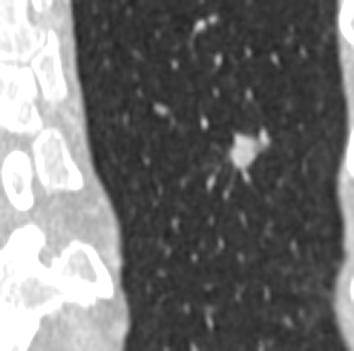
CT of the lungs, magnified coronal reconstruction, lung window (level -450, width 1500 HU).
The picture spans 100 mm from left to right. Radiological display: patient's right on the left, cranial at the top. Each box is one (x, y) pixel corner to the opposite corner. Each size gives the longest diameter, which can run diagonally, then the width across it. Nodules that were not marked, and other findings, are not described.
There is a solid nodule in the lung, measuring about 1.1 x 0.8 cm. It lies within (231, 131) to (262, 169).